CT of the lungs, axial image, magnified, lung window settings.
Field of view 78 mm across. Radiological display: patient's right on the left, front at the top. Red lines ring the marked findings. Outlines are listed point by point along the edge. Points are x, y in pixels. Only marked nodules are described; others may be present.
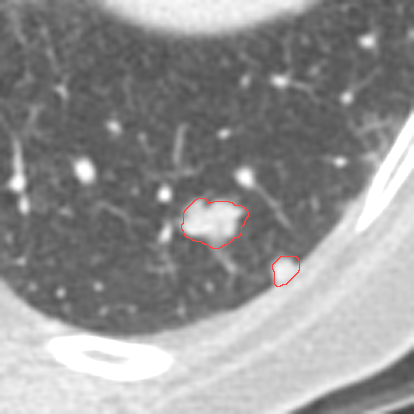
Findings: This slice shows two pulmonary nodules. (1) Solid nodule, 1.2 x 0.9 cm, outline 185,213 186,234 213,246 237,235 246,215 240,207 208,205 204,200. (2) Nodule, 0.6 x 0.4 cm, against the costal pleura, outline 295,258 281,258 274,265 277,284 296,271.
Summary: Two pulmonary nodules, the largest 1.2 cm on this slice.